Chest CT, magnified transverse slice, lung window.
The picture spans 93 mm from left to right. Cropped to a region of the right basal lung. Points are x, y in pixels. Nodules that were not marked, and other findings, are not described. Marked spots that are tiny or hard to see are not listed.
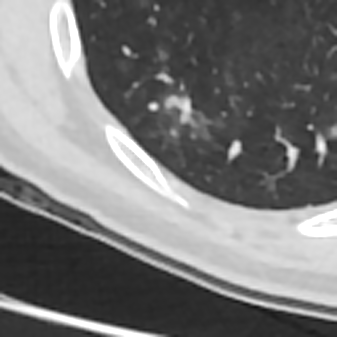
Findings: A solid nodule is seen in the right basal zone; it measures about 6 x 4 mm on this slice. It is larger on the slices above. Position: (174, 102).